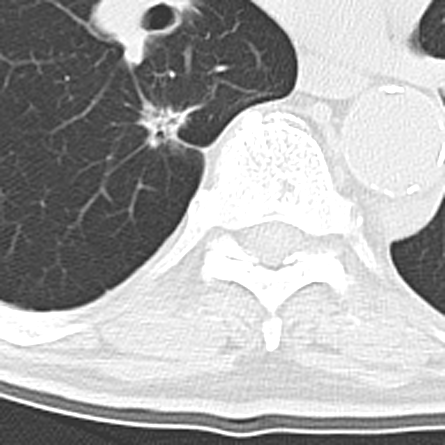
CT of the chest, targeted axial image, lung window settings.
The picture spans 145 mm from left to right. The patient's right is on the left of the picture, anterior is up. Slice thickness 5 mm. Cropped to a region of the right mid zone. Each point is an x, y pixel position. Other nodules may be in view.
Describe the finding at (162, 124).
Lung nodule in the mid zone of the right lung, about 2.0 x 1.6 cm.